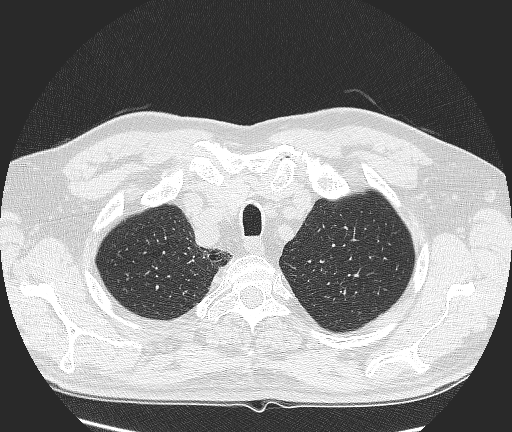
CT of the chest, series of six axial images, cranial to caudal, lung window settings.
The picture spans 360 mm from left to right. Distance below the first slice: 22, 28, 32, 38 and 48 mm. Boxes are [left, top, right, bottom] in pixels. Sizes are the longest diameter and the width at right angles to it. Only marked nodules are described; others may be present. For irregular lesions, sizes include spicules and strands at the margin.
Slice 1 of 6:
No nodule is marked on this slice.
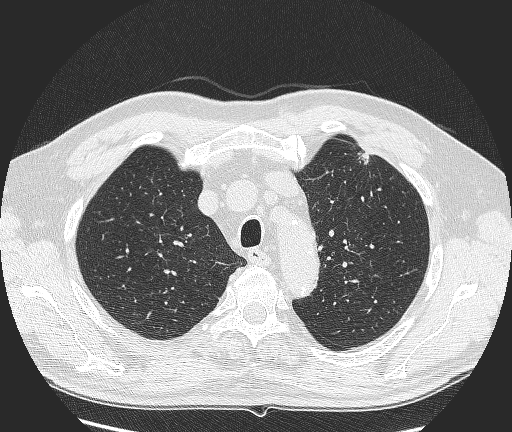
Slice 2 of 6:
Solid nodule in the left upper lobe, anterior, about 11 x 7 mm. It is larger on the slices below. It lies within [357, 152, 368, 165].
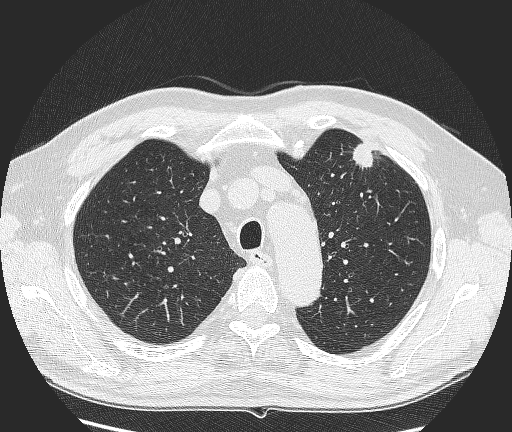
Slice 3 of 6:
This slice shows a solid nodule of about 20 x 16 mm in the left upper lobe, anterior, in contact with the chest wall pleura. It is dense throughout, with no ground-glass part. Its bounding box is [352, 143, 375, 170].
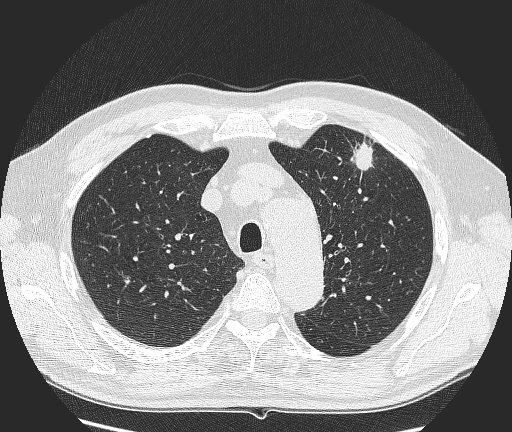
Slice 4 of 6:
A solid nodule is seen in the left upper lobe, anteriorly, abutting the pleura; it measures about 24 x 15 mm on this slice. Location on the image: [353, 137, 375, 170].
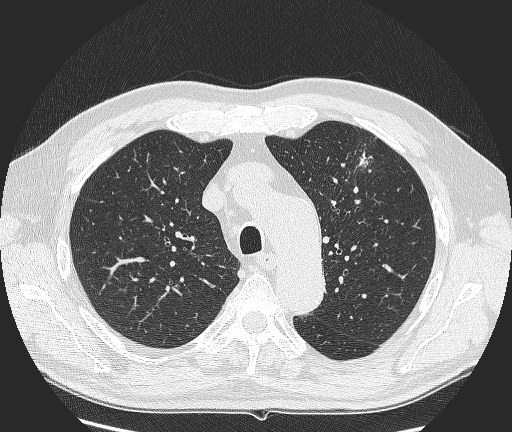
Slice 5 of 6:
A solid nodule is seen in the left upper lobe, anterior; it measures about 14 x 12 mm on this slice. This slice passes near its lower edge. Location on the image: [357, 151, 372, 169].
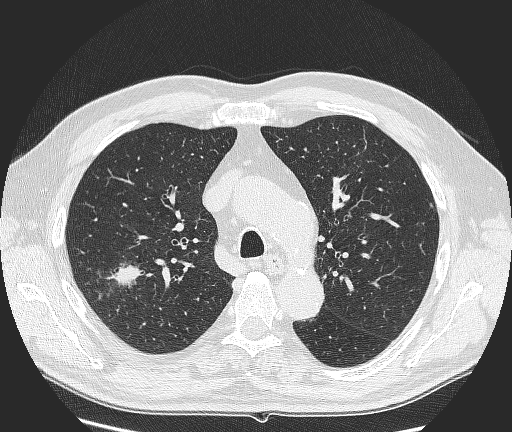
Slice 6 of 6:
A solid mass is seen in the right upper lobe; it measures about 21 x 16 mm on this slice. Its bounding box is [111, 266, 139, 288].
Summary: These slices show two nodules, one in each lung.